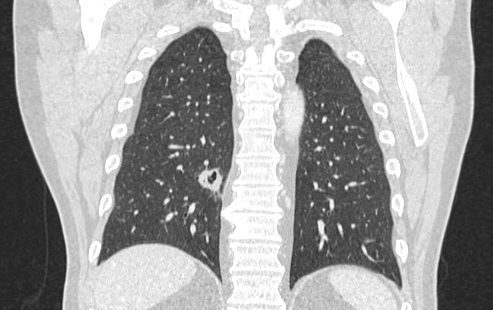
CT of the lungs, contrast-enhanced, coronal reformat, lung window.
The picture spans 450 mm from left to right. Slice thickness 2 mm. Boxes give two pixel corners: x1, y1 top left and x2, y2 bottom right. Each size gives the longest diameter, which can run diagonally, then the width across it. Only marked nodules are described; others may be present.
Solid pulmonary nodule in the right lung, about 26 x 22 mm. Location on the image: x1=198 y1=169 x2=222 y2=193.